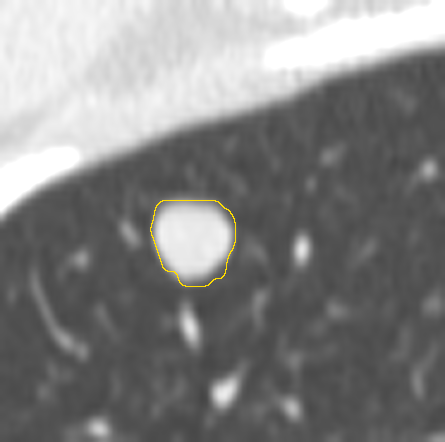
Chest CT, sagittal reconstruction, magnified, lung window (level -600, width 1500 HU).
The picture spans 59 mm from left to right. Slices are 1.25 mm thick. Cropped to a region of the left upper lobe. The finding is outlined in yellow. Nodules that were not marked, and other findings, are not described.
FINDINGS: This plane shows a round solid pulmonary nodule of about 1.3 x 1.1 cm in the left upper lobe. It is of uniform soft-tissue density and hides the vessels within it.
Conclusion: Solid pulmonary nodule in the left upper lobe, 1.3 cm.